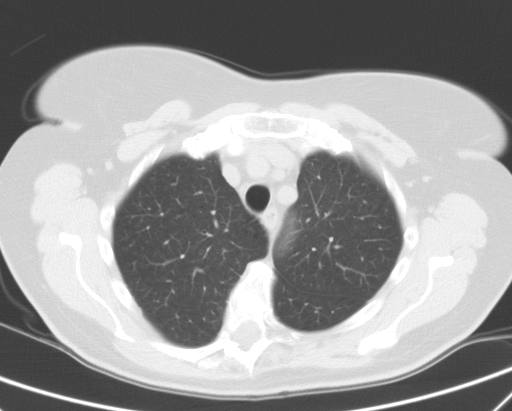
CT of the chest, four axial slices from top to bottom, lung window settings.
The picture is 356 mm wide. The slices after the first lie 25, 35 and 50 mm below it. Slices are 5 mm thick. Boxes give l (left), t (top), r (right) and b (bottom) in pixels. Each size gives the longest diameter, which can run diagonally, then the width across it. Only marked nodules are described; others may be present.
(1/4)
No nodule is marked on this slice.
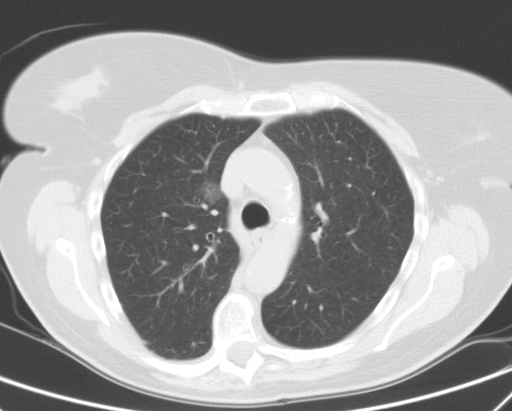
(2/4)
A nodule is seen in the right lung; it measures about 1.5 x 1.4 cm on this slice. It lies within l=203, t=184, r=222, b=204.
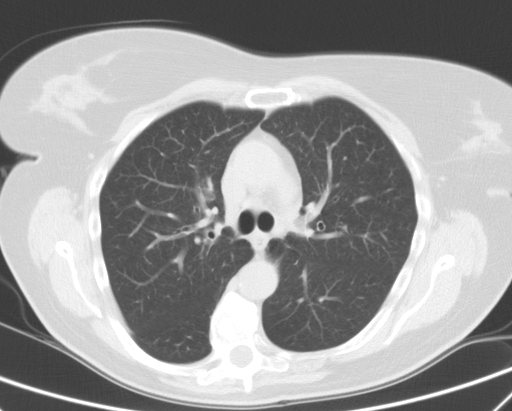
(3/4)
The nodule measures about 1.2 x 0.8 cm here. Position: l=201, t=187, r=214, b=201.
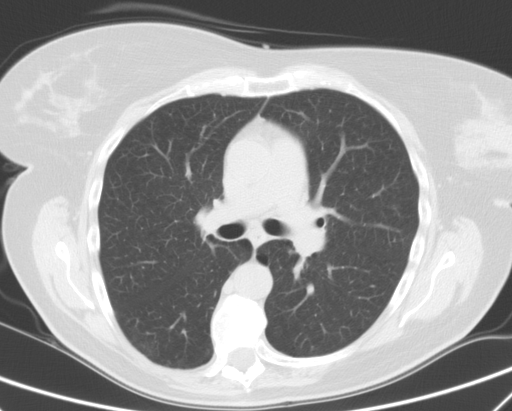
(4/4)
No marked nodule on this slice.
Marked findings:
Nodule in the right lung, up to 1.5 cm on these images.